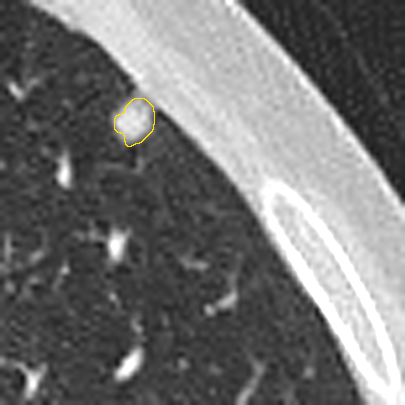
Thoracic CT, enlarged axial slice, lung window.
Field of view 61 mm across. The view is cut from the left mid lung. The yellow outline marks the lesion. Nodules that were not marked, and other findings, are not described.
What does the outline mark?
There is a solid lung nodule in the mid zone of the left lung, measuring about 0.7 x 0.6 cm.